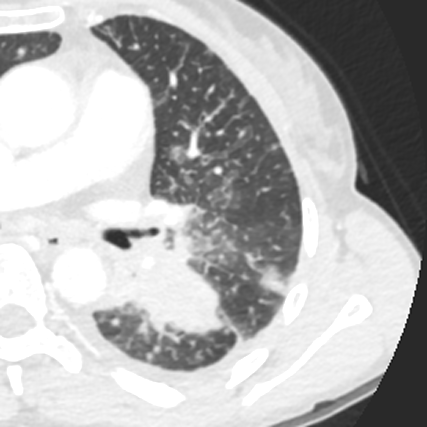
CT of the lungs, series of seven enlarged axial images, cranial to caudal, lung window settings.
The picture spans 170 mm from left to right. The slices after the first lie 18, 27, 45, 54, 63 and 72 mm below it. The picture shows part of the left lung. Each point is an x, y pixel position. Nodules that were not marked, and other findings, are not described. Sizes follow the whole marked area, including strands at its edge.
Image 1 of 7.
This slice shows at least two lesions. (1) Lung nodule, 4 mm, close to the pleura, at (22, 51). (2) Group of merging nodules or irregular mass, 52 x 44 mm, in the left lung, at (160, 281).
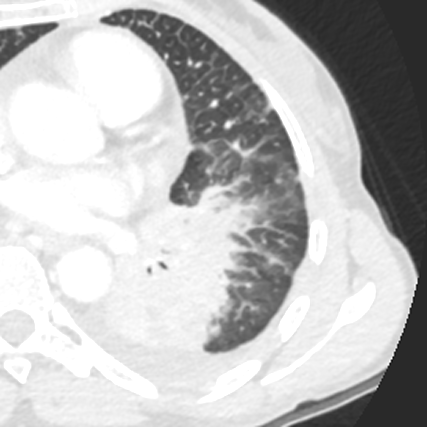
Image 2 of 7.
A solid mass is seen in the left lung; it measures about 75 x 57 mm on this slice.
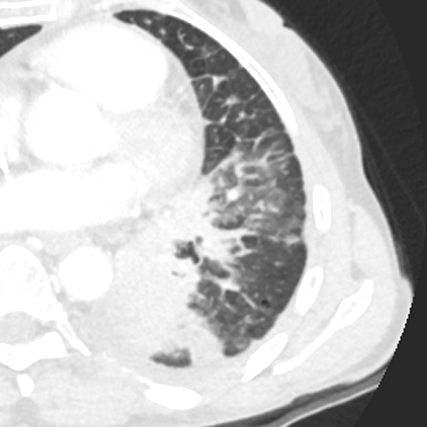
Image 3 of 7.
This slice shows a group of merging nodules or irregular mass of about 94 x 59 mm in the left lung.
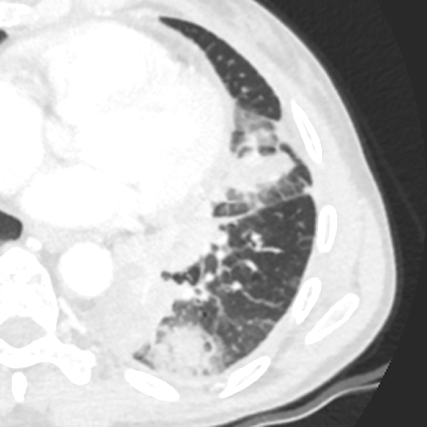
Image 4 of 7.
Irregular mass or group of merging nodules in the left lung, about 116 x 61 mm.
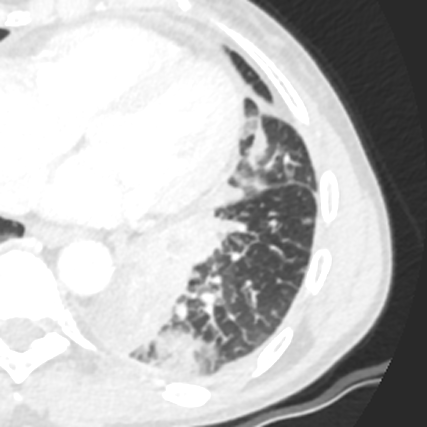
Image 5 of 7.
This slice shows an irregular mass or group of merging nodules of about 95 x 54 mm in the left lung.
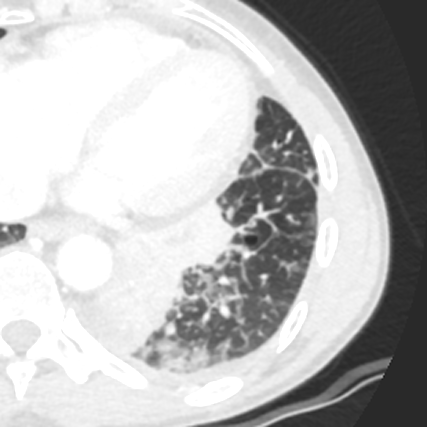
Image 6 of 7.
Irregular mass or group of merging nodules in the left lung, about 73 x 47 mm.
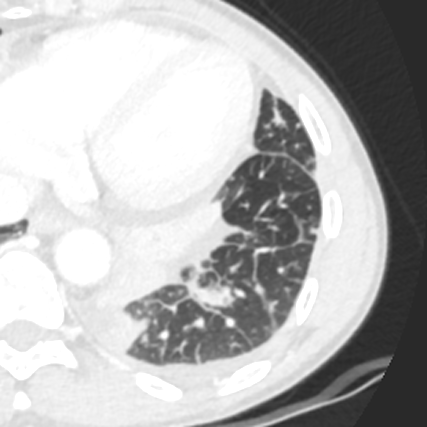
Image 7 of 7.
Group of merging nodules or irregular mass in the left lung, about 54 x 27 mm. This slice passes near its lower edge.
Impression: Multiple pulmonary lesions.